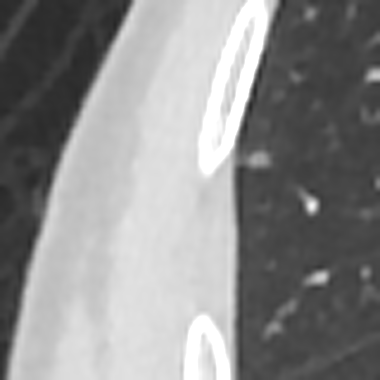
Thoracic CT, magnified transverse slice, lung window settings.
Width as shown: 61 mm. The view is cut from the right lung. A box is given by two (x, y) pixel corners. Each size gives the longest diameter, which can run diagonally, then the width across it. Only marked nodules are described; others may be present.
There is a lung nodule in the right lung, measuring about 0.3 x 0.3 cm. It lies within (254, 152)-(270, 170).